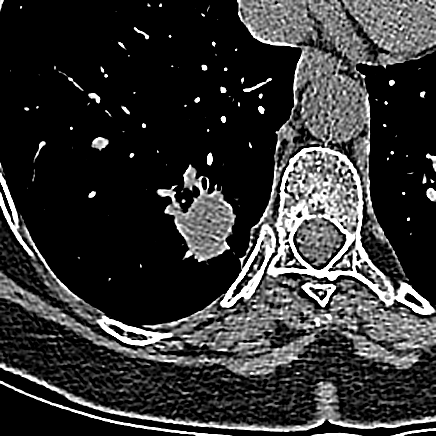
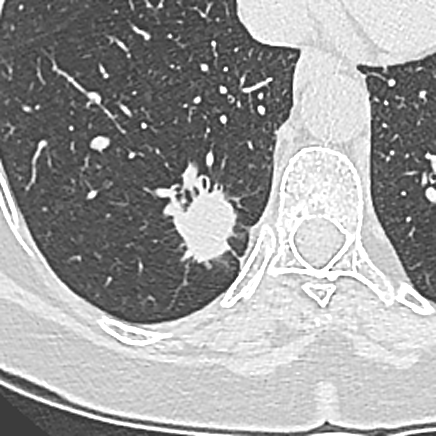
CT of the chest, axial slice, magnified, mediastinal window, then lung window.
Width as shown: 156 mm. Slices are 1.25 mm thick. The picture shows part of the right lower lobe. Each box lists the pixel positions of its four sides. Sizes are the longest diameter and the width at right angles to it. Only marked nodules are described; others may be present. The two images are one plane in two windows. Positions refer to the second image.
Solid pulmonary nodule in the right lower lobe, about 27 x 22 mm. It is of uniform soft-tissue density and hides the vessels within it. It is of soft-tissue attenuation, about 50 HU. Location on the image: left=173, top=189, right=236, bottom=262.